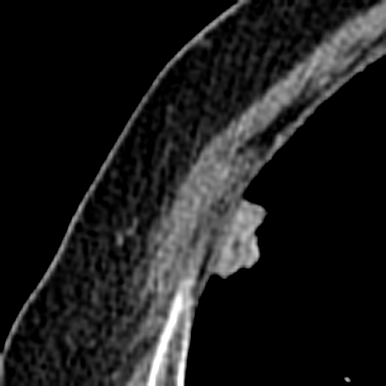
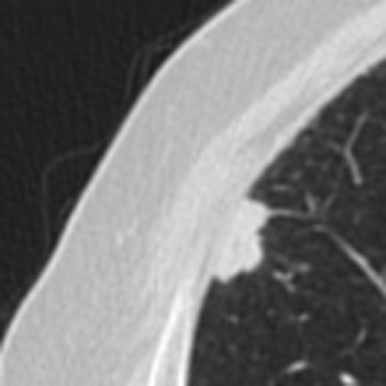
CT of the chest, several views of one nodule.
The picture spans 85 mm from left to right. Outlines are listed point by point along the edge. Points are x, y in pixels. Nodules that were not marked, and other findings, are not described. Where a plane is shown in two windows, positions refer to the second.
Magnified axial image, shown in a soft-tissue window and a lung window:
A solid nodule is seen in the lung, in contact with the chest wall pleura; it measures about 20 x 10 mm on this slice. On the soft-tissue window it remains visible, about 10 HU. Outline: 258,204 242,205 228,227 218,254 218,282 224,287 264,262 260,239 266,214.
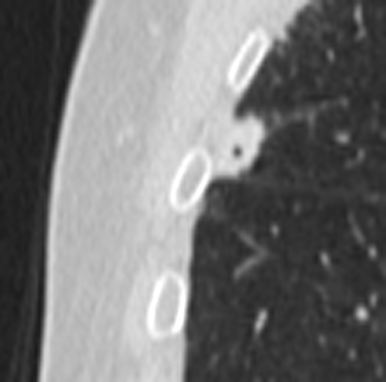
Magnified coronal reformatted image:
Solid nodule in the lung, about 15 x 9 mm. Its edge follows 263,118 242,118 232,125 219,159 221,171 245,172 253,165 267,135.
IMPRESSION: Solid nodule in the lung. It is 20 x 10 mm at its widest and spans 12 mm craniocaudally.